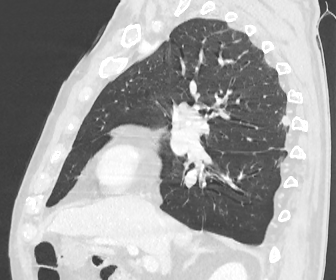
Thoracic CT, sagittal reformatted image, lung window.
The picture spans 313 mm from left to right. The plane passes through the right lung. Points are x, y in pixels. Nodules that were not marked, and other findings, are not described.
{"findings": "There is a solid nodule in the right mid zone, posteriorly, measuring about 1.1 x 0.8 cm.", "appearance": "It is of uniform soft-tissue density and hides the vessels within it.", "position": "(286, 122).", "impression": "Solid nodule in the mid zone of the right lung, 1.1 cm."}